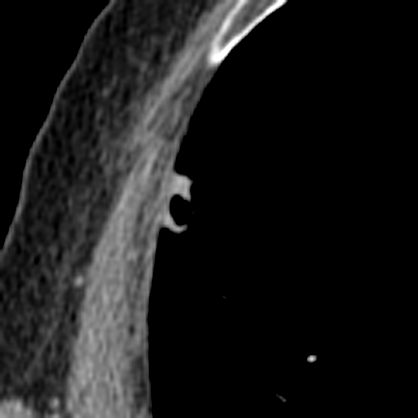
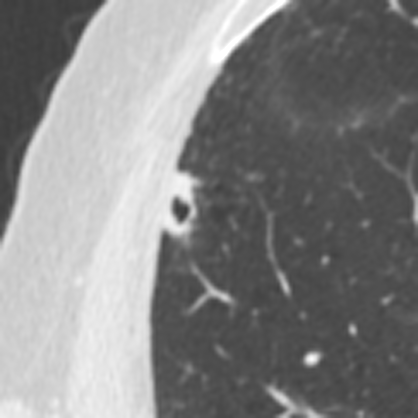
CT of the chest, several views of one lesion.
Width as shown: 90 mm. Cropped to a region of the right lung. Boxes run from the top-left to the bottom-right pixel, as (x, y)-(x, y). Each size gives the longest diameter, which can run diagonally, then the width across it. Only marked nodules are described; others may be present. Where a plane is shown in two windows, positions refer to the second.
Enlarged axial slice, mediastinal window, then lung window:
There is an ovoid lesion in the right lung, in contact with the chest wall pleura, measuring about 17 x 9 mm. It contains a lucency, either an air bronchogram or cavitation. It lies within (164, 171)-(201, 248).
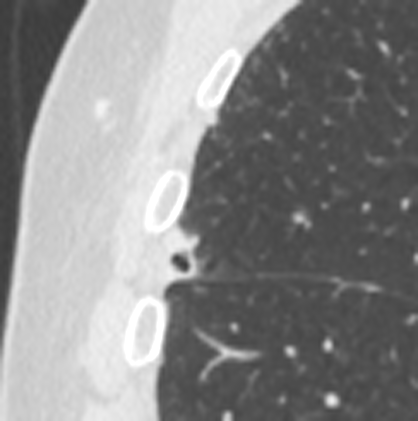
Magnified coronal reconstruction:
A lesion is seen in the right lung; it measures about 12 x 9 mm on this plane. Its bounding box is (165, 231)-(202, 281).
Summary: Lesion in the right lung. It has a volume of about 830 mm³ and a craniocaudal extent of 11 mm.